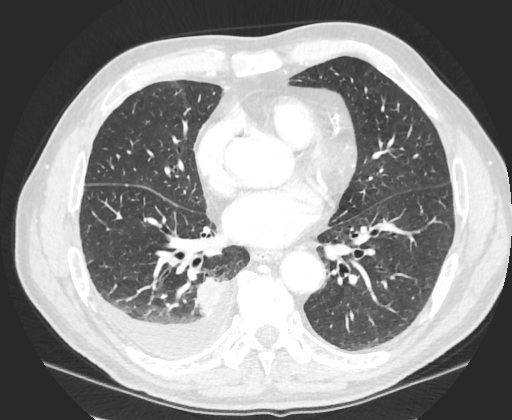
CT of the chest, contrast-enhanced, axial image, lung window (level -550, width 1400 HU).
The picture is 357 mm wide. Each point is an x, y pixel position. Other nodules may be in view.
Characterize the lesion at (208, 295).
Solid nodule in the right lower lobe, posterior, about 29 by 17 mm.